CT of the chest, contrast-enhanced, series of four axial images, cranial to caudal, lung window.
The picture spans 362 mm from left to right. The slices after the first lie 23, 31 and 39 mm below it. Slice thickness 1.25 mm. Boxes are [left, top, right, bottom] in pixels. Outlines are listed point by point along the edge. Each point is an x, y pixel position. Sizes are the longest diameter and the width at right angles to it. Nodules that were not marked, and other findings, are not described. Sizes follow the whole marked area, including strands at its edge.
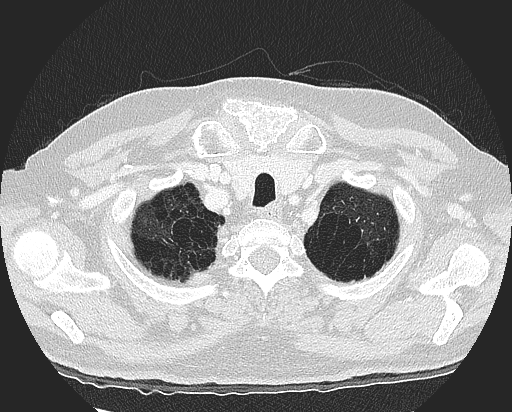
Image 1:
No nodule is recorded at this level.
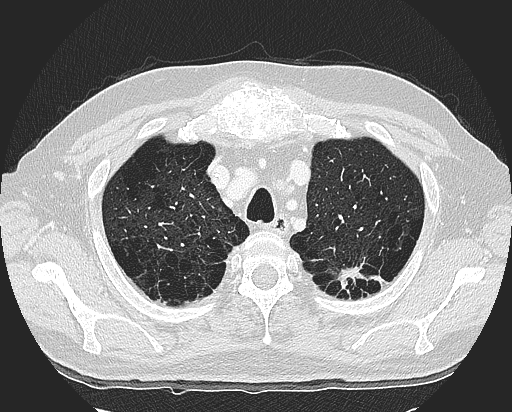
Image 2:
This slice shows a solid nodule of about 18 x 16 mm in the left upper zone, posteriorly. It lies within [339, 267, 364, 288].
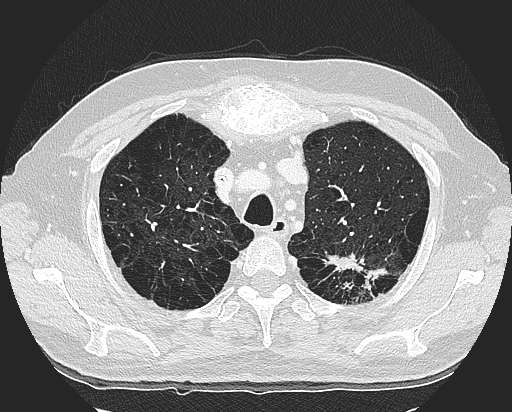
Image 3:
There are two pulmonary nodules on this slice. (1) 27 x 12 mm solid nodule in the left upper lung, posterior, peripheral, within [327, 255, 363, 273]. (2) Solid nodule, 20 x 12 mm, in the upper zone of the left lung, posteriorly, subpleural, outline 384,268 378,268 367,272 368,275 363,277 364,286 370,289 369,284 370,280 377,279 380,275 388,274.
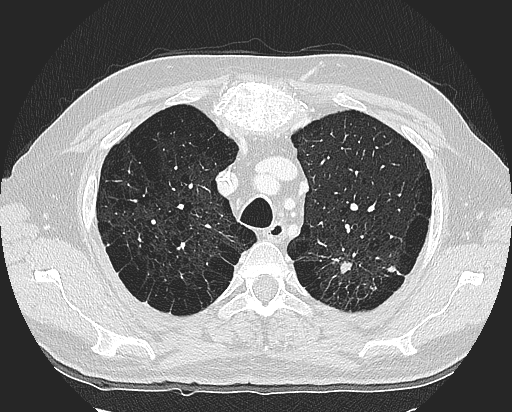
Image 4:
This slice shows a solid nodule of about 10 x 7 mm in the upper zone of the left lung, posterior. Location on the image: [341, 261, 352, 273].
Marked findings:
These slices show multiple nodules in the left lung.